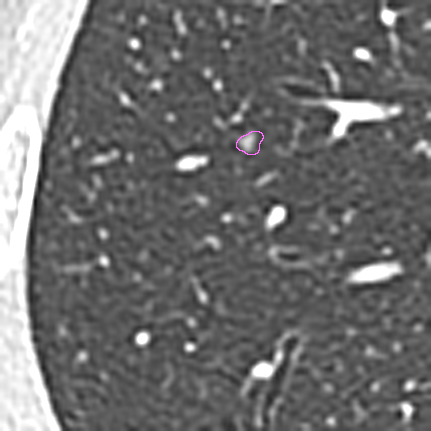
CT of the lungs, enlarged axial image, lung window.
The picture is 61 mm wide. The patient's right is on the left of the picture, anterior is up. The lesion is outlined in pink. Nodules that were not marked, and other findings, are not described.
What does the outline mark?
There is a nodule in the lung, surrounded by aerated lung, measuring about 4 mm.